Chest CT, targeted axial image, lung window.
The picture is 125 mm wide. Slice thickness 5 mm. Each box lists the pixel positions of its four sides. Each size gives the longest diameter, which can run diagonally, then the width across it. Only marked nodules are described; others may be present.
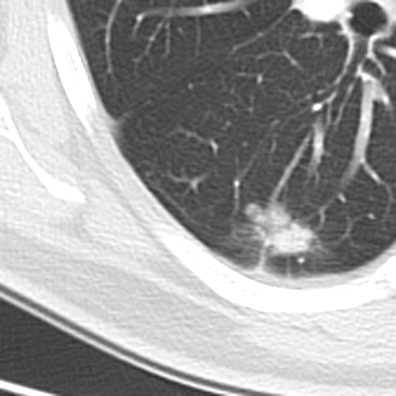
There is a nodule in the lung, measuring about 25 x 15 mm. Location on the image: left=245, top=205, right=316, bottom=256.